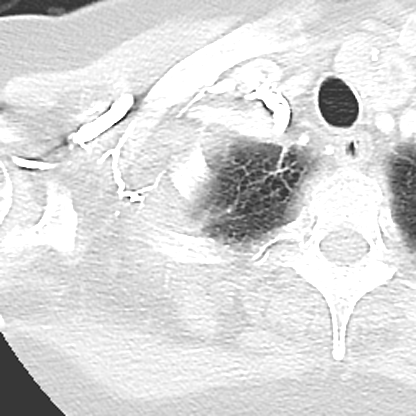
Thoracic CT, four enlarged axial slices from top to bottom, lung window (level -600, width 1500 HU).
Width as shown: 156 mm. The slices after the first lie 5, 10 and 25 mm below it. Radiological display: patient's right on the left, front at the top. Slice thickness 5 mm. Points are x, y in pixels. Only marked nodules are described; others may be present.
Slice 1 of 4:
There is a solid lesion in the lung, measuring about 4 mm. It lies at (287, 145).
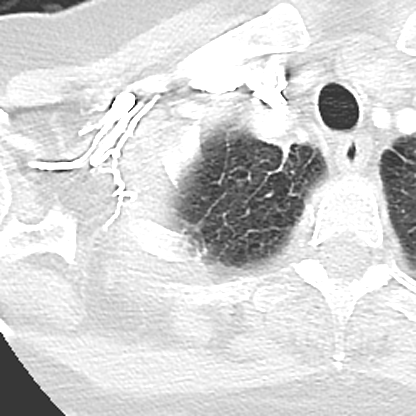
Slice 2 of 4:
There is a solid lesion in the lung, measuring about 6 mm. Location on the image: (286, 145).
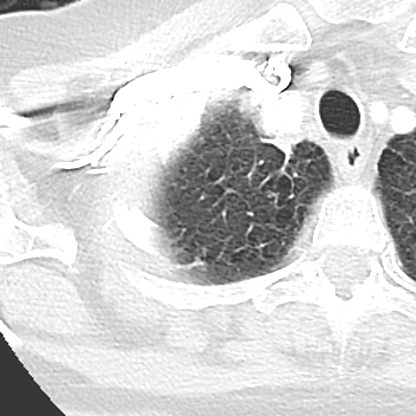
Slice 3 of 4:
This slice shows a solid lesion of about 7 mm in the lung. It lies at (285, 145).
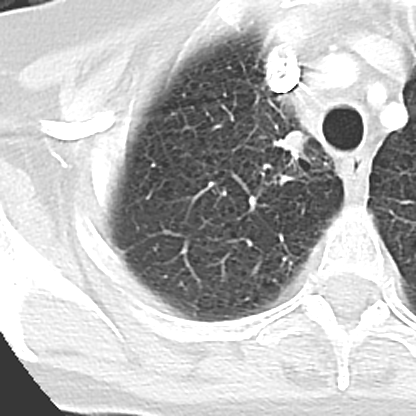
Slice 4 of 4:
A solid lesion is seen in the lung, against the mediastinum or hilum; it measures about 10 x 10 mm on this slice.
Conclusion: Solid lesion in the lung, up to 10 mm on these images.